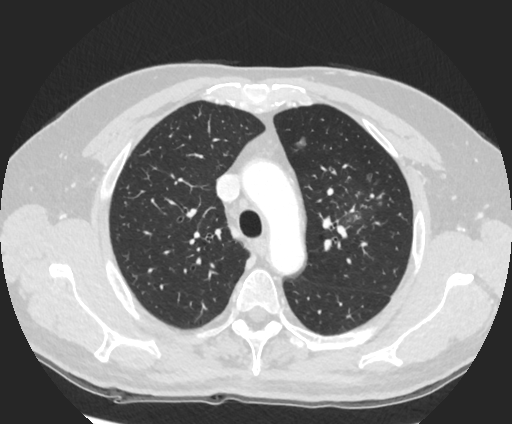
Chest CT, contrast-enhanced, an overview slice, then enlarged views.
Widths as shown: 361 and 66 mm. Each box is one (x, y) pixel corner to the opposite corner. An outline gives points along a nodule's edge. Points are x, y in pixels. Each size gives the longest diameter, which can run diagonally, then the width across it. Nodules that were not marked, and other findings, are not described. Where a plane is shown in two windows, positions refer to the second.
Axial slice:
There are two pulmonary nodules on this slice. (1) 7 mm pure ground-glass lung nodule in the left upper lobe, anterior, surrounded by aerated lung, within (299, 137) to (306, 146). (2) Ground-glass lung nodule, 7 x 4 mm, in the left upper lobe, away from the chest wall, at (370, 176).
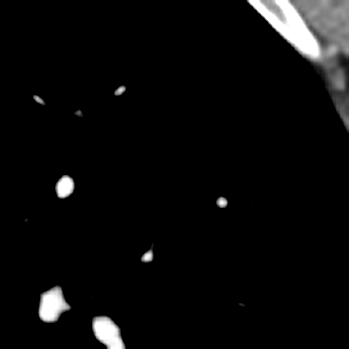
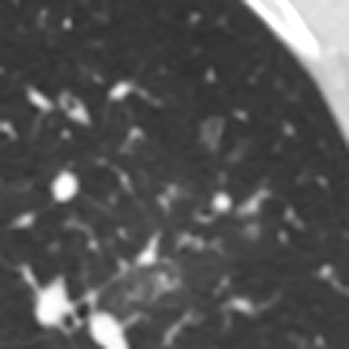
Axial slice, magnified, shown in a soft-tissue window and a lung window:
This slice shows a ground-glass lung nodule of about 7 x 4 mm in the left upper lobe, away from the chest wall. No solid component is seen. It is not visible on the soft-tissue window. Outline: 221,116 207,121 203,144 213,153 224,136.
Summary: Two nodules are seen on these slices in the left lung.